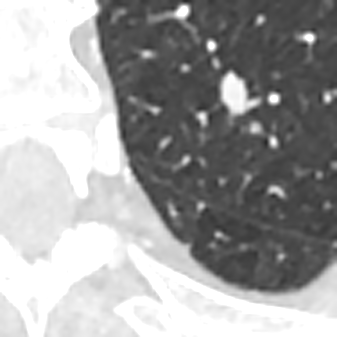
Thoracic CT, axial slice, magnified, lung window settings.
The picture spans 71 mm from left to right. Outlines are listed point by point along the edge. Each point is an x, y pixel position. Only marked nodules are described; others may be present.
This slice shows a solid nodule of about 9 x 6 mm in the lung, surrounded by aerated lung. Its edge follows (229, 75) (222, 85) (226, 105) (242, 116) (246, 87).